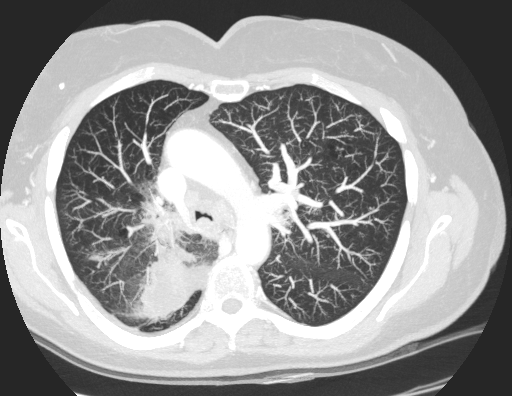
CT of the lungs with intravenous contrast, 11 mm axial MIP, lung window.
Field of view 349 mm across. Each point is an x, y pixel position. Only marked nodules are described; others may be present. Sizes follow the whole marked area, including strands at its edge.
There is an irregularly shaped solid mass in the right lung, posterior, measuring about 8.3 x 5.3 cm. It lies at (172, 282).